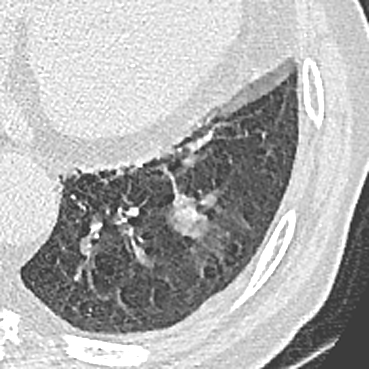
Chest CT, series of eight magnified axial images, cranial to caudal, lung window settings.
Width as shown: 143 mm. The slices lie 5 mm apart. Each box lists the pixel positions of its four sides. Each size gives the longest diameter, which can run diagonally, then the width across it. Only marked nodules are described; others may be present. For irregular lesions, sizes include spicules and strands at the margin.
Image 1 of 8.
Solid mass in the lung, about 22 by 18 mm. It is larger on the slices below. Its bounding box is left=169, top=190, right=216, bottom=239.
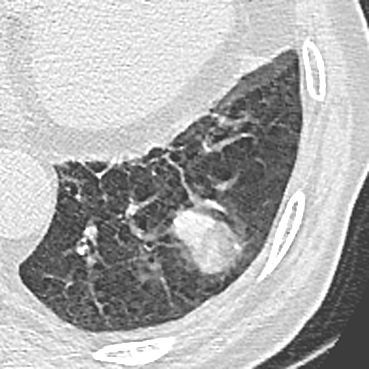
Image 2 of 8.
About 29 by 22 mm here. Its bounding box is left=173, top=209, right=241, bottom=275.
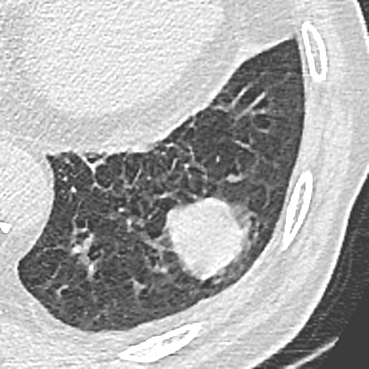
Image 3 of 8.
The mass measures about 33 by 32 mm here. It is of uniform soft-tissue density and hides the vessels within it. It lies within left=164, top=198, right=246, bottom=281.
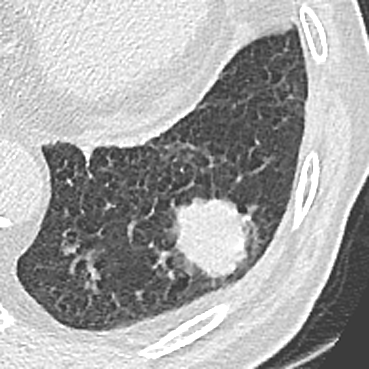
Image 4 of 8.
About 34 by 32 mm here. Location on the image: left=173, top=196, right=250, bottom=277.
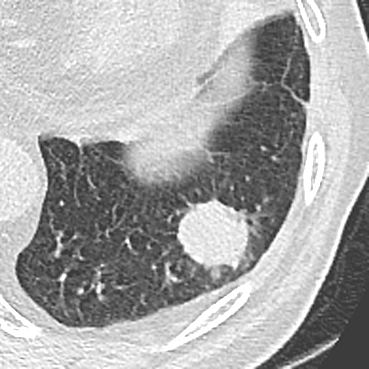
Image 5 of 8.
About 32 by 29 mm here. Position: left=175, top=200, right=248, bottom=282.
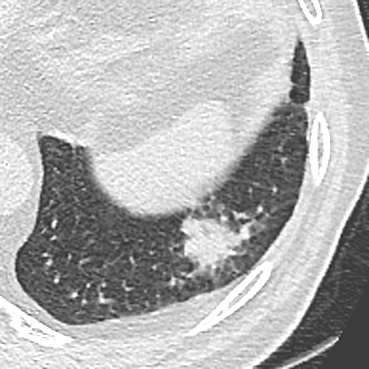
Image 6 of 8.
At this level it is about 28 by 24 mm. Its bounding box is left=181, top=215, right=251, bottom=269.
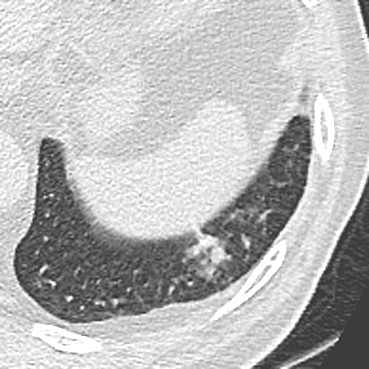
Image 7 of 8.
About 16 by 15 mm here. It is larger on the slices above. Its bounding box is left=185, top=234, right=223, bottom=275.
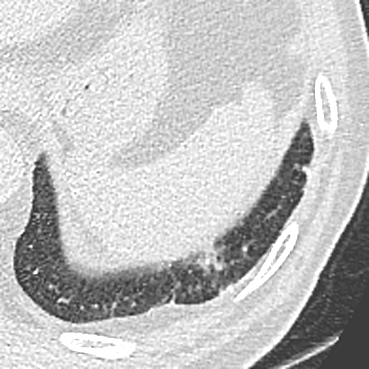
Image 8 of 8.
The mass measures about 12 by 10 mm here. It is larger on the slices above. Position: left=198, top=244, right=225, bottom=271.
Impression: Solid mass in the lung, up to 34 mm on these images.